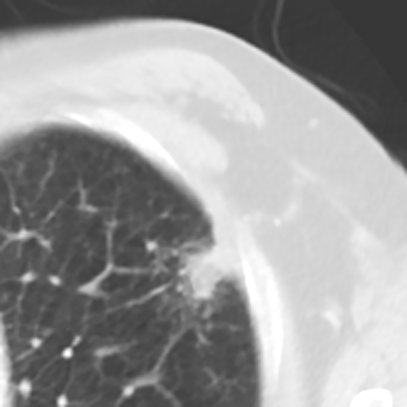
Thoracic CT, axial image, magnified, lung window settings.
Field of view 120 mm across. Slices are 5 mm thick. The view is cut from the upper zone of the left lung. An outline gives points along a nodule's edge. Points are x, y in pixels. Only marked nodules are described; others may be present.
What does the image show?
There is a solid mass in the left upper lung, measuring about 18 by 16 mm.
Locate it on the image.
Its edge follows 215,243 181,255 183,281 196,301 210,301 230,279 227,255.